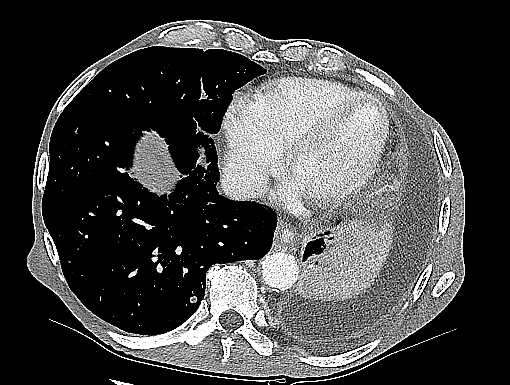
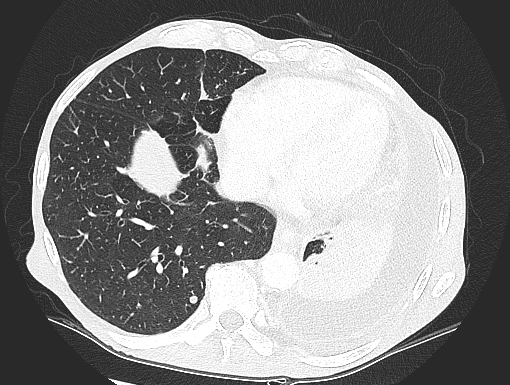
Chest CT, contrast-enhanced, axial slice, mediastinal window, then lung window.
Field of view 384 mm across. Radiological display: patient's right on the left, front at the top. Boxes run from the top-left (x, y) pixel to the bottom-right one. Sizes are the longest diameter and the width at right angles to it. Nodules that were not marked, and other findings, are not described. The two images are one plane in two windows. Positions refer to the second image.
FINDINGS: There is a solid nodule in the right lower lobe, posterior, measuring about 6 mm. Position: (190, 296) to (197, 303).
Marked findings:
Right lower lobe: solid nodule, 6 mm in average diameter.